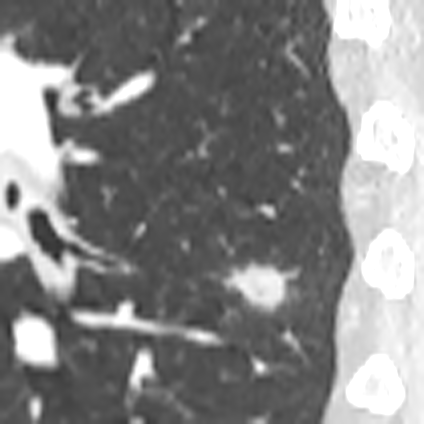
CT of the chest, targeted sagittal reformatted image, lung window (level -600, width 1500 HU).
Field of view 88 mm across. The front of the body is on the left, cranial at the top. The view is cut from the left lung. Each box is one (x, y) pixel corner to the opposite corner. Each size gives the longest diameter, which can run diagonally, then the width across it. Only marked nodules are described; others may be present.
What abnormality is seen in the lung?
This plane shows a solid lung nodule of about 15 x 10 mm in the left lung.
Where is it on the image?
Its bounding box is (220, 260) to (292, 308).